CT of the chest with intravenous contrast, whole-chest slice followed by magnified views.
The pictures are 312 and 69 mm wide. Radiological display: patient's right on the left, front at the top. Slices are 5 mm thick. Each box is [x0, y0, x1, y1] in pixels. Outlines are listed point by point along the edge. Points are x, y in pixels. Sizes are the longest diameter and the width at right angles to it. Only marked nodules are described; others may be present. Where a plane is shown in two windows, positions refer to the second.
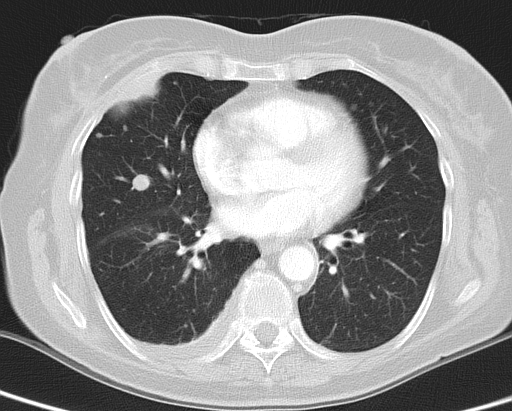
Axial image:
Six lesions are seen on this slice. (1) Pulmonary nodule, 4 mm, in the right lower lung, anteriorly, at (98, 135). (2) Pulmonary nodule, 4 mm, in the right lower lung, anterior, at (125, 128). (3) Solid lesion, 41 x 15 mm, in the right lung, anteriorly, outline 164,73 143,79 124,91 111,105 111,114 113,117 124,117 127,114 131,104 142,97 155,97 159,93 159,86 163,80. (4) 11 x 10 mm solid pulmonary nodule in the right lung, away from the chest wall, outline 143,173 137,174 132,180 132,184 140,190 145,190 148,186 148,179. (5) Pulmonary nodule, 4 mm, in the lower zone of the left lung, anteriorly, within [351, 104, 357, 110]. (6) Pulmonary nodule, 3 mm, in the left lower zone, anterior, at (370, 104).
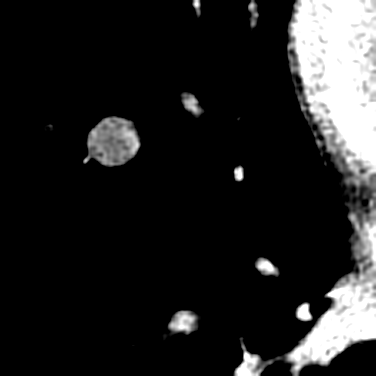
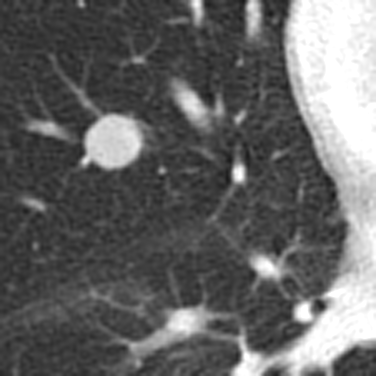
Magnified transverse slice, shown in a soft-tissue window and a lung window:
This slice shows a solid pulmonary nodule of about 11 x 10 mm in the right lung, away from the chest wall. It is of uniform soft-tissue density and hides the vessels within it. Outline: 122,111 100,114 83,135 84,148 112,169 128,168 139,153 139,132.
Summary: These slices show multiple lesions in both lungs.